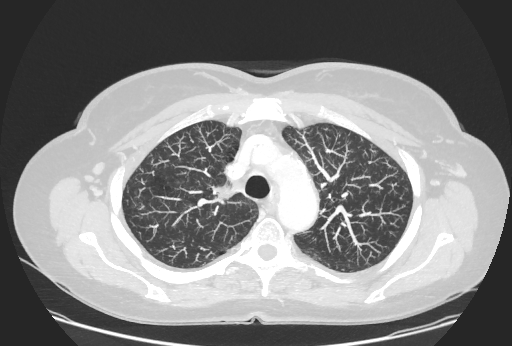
Chest CT, contrast-enhanced, axial maximum intensity projection, 9 mm slab, lung window.
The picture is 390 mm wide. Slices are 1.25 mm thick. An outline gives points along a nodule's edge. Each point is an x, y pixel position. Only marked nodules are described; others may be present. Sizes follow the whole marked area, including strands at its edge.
On this image: Irregularly shaped solid lung nodule in the upper zone of the right lung, about 1.9 x 1.7 cm. Its outline runs through 236,190 232,189 228,183 225,187 216,185 212,187 214,193 218,195 217,197 215,196 215,202 223,203 225,199 231,198.
Impression: 1.9 cm solid lung nodule in the upper zone of the right lung.